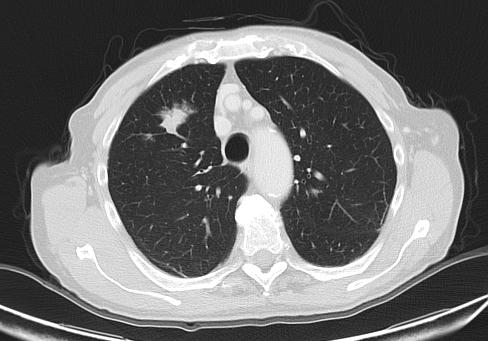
CT of the lungs, axial slice, lung window.
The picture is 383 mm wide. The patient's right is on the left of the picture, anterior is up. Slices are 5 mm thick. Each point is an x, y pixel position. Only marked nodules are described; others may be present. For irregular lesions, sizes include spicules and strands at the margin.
{"findings": "An irregular nodule or cluster of touching nodules is seen in the right upper lobe, anterior, away from the chest wall; it measures about 30 x 19 mm on this slice.", "position": "(172, 119)."}